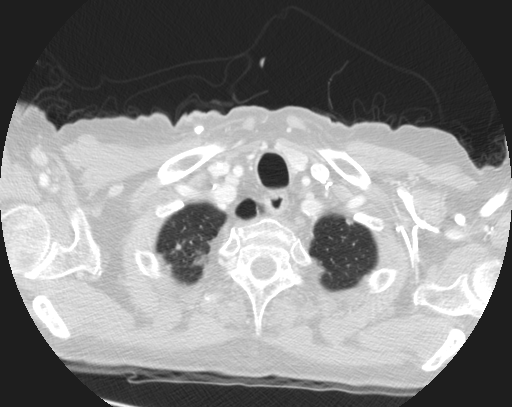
CT of the lungs, contrast-enhanced, axial slice, lung window (level -450, width 1500 HU).
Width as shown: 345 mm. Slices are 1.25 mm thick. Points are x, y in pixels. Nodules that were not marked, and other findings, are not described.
Findings: There are two pulmonary nodules on this slice. (1) Nodule, 0.5 x 0.4 cm, in the upper zone of the right lung, peripheral, at (178, 247). (2) 0.5 x 0.4 cm nodule in the left upper lung, at (350, 222).
Summary: Two pulmonary nodules, one in each lung, the largest 0.5 cm on this slice.